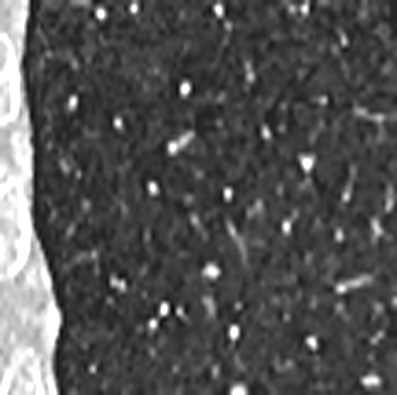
Chest CT, coronal reconstruction, magnified, lung window.
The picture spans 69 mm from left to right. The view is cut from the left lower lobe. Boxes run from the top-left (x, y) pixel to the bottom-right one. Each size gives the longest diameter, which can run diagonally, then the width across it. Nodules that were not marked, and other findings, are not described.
Description: There are two pulmonary nodules on this plane. (1) 0.3 x 0.3 cm lung nodule in the left lower lobe, within (203, 263) to (219, 279). (2) Lung nodule, 0.3 x 0.2 cm, in the left lung, within (365, 374) to (378, 389).
Conclusion: Two pulmonary nodules, the largest 0.3 cm on this plane.